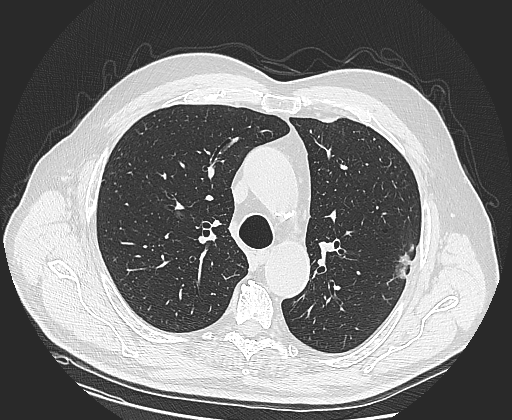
Chest CT, non-contrast, axial slice, lung window settings.
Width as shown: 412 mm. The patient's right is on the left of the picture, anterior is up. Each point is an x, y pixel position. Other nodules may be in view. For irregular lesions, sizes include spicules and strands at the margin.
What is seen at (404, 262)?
Nodule in the left lung, in contact with the chest wall pleura, about 30 x 12 mm.